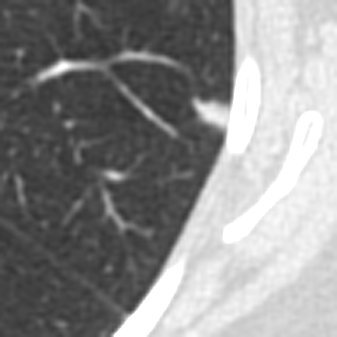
Chest CT, magnified transverse slice, lung window.
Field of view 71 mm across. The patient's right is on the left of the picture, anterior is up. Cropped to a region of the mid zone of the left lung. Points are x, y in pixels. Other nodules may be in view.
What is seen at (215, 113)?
Oval solid lung nodule in the left mid zone, against the costal pleura, about 0.9 x 0.6 cm.